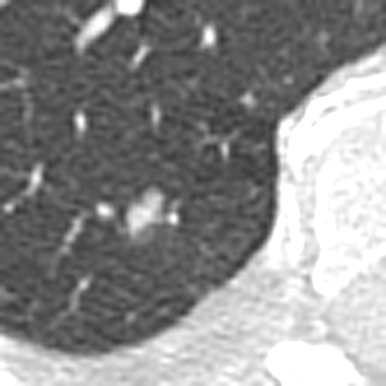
Chest CT, five enlarged axial slices from top to bottom, lung window (level -600, width 1600 HU).
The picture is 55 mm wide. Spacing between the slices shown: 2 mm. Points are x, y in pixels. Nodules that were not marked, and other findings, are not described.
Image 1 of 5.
This slice shows a solid nodule of about 8 x 5 mm in the lung. This slice passes near its upper edge. It lies at (150, 214).
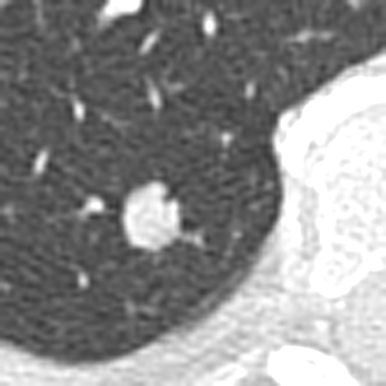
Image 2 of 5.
There is a solid nodule in the lung, measuring about 10 x 9 mm. It is dense throughout, with no ground-glass part.
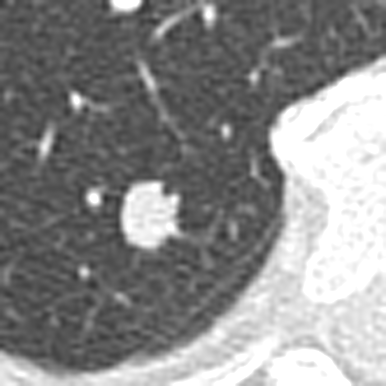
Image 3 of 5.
A solid nodule is seen in the lung; it measures about 10 x 8 mm on this slice.
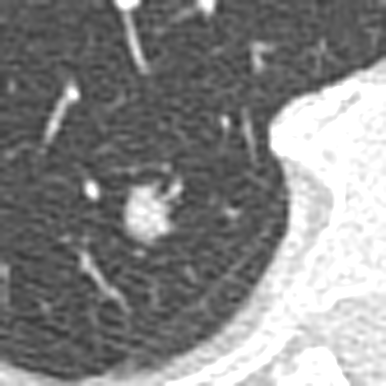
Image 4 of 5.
A solid nodule is seen in the lung; it measures about 9 x 7 mm on this slice. Position: (149, 219).
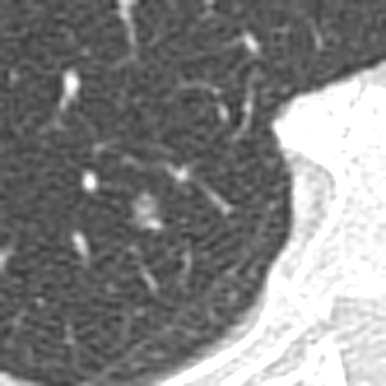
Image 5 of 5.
A solid nodule is seen in the lung; it measures about 5 mm on this slice. It is larger on the slices above. Location on the image: (148, 213).
Conclusion: Solid nodule in the lung. It has a volume of about 460 mm³ and a craniocaudal extent of 10 mm.